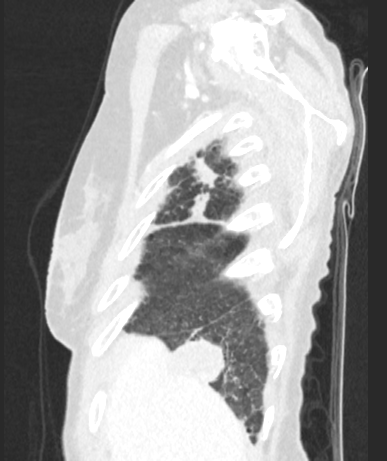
Chest CT, contrast-enhanced, sagittal reformatted image, lung window (level -550, width 1400 HU).
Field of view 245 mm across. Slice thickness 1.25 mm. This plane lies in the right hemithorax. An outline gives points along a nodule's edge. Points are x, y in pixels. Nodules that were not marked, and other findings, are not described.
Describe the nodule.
This plane shows an ovoid solid lesion of about 37 by 28 mm in the lower zone of the right lung.
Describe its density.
It is dense throughout, with no ground-glass part.
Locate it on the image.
Outline: 167,360 170,366 170,373 181,373 183,376 201,381 215,379 224,367 222,349 208,341 186,341 185,345 170,354 171,359.